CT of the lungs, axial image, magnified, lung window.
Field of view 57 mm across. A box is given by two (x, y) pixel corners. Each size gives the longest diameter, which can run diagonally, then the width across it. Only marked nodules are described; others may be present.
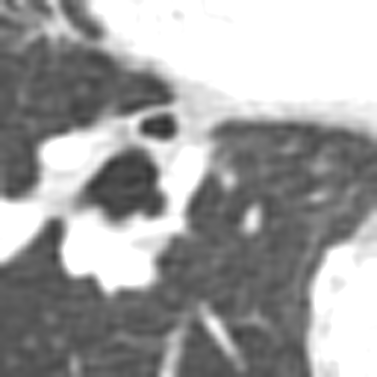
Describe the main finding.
Nodule in the lung, away from the chest wall, about 0.5 x 0.3 cm.
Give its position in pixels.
Its bounding box is (242, 207)-(264, 235).